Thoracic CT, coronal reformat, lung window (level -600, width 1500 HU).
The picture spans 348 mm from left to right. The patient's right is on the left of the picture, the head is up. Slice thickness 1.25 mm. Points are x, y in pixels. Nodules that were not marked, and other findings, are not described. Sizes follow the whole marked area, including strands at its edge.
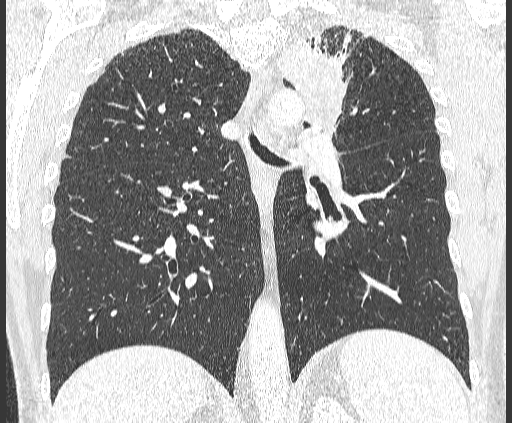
This plane shows an irregularly shaped solid mass of about 67 by 53 mm in the left upper lung. It lies at (320, 78).